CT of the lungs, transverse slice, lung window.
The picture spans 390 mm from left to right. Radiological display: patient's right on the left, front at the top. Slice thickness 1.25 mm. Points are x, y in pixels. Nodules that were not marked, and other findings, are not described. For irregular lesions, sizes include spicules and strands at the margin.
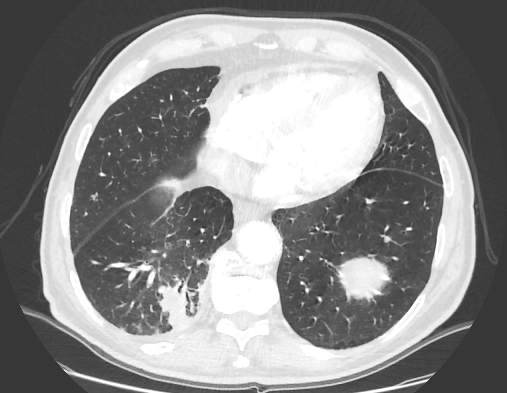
On this image: There is a solid mass in the right basal zone, posterior, measuring about 32 by 19 mm. It is larger on the slices above. It lies at (174, 303).